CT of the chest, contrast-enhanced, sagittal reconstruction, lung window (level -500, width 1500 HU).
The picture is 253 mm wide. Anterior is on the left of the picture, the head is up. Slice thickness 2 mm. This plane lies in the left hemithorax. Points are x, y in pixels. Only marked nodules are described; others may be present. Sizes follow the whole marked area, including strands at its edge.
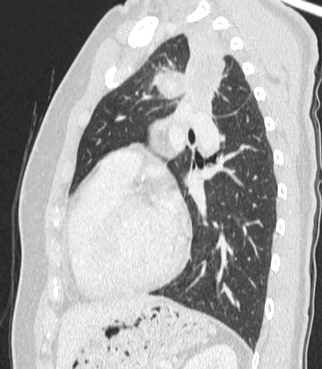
Irregular solid mass in the apical zone of the left lung, about 6.3 x 4.3 cm. It is of uniform soft-tissue density and hides the vessels within it. Position: (203, 74).